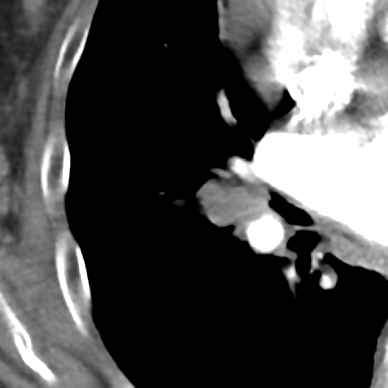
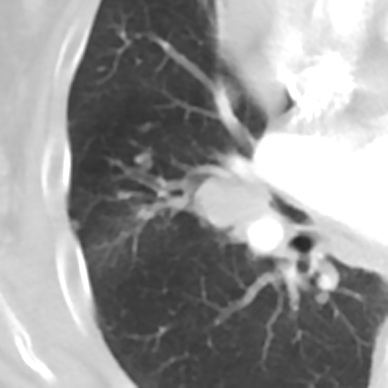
Chest CT, enlarged axial image, shown in a soft-tissue window and a lung window.
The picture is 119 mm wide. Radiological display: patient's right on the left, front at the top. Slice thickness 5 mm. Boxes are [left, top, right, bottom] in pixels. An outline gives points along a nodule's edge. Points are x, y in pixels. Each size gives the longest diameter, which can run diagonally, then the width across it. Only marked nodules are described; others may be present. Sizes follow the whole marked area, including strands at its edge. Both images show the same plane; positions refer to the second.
{"findings": "This slice shows at least two lesions. (1) Group of merging nodules or irregular mass, 32 by 21 mm, abutting the mediastinal or hilar structures, outline 171,201 170,207 175,212 192,213 200,217 204,229 224,229 234,245 243,243 251,223 274,214 268,191 220,174 208,178 193,195 175,197. (2) 5 mm nodule, within [314, 294, 330, 305].", "impression": "Multiple pulmonary lesions, up to 32 mm here."}